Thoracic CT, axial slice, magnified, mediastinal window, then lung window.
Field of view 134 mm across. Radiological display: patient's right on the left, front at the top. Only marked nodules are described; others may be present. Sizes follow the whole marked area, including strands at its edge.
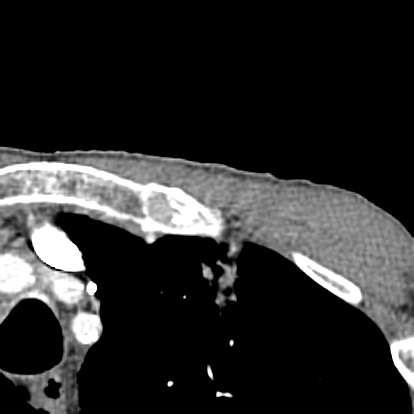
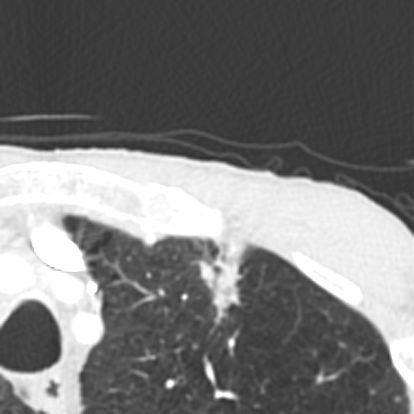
- Findings: There is an irregularly shaped solid nodule in the lung, against the costal pleura, measuring about 26 by 18 mm.
- Impression: 26 mm solid nodule in the lung.